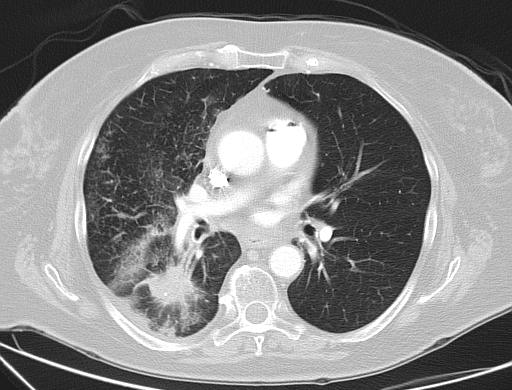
CT of the lungs, contrast-enhanced, axial image, lung window.
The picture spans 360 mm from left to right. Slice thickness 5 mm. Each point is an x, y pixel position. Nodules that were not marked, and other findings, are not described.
This slice shows a solid mass of about 32 x 31 mm in the right lung, posterior. Position: (172, 286).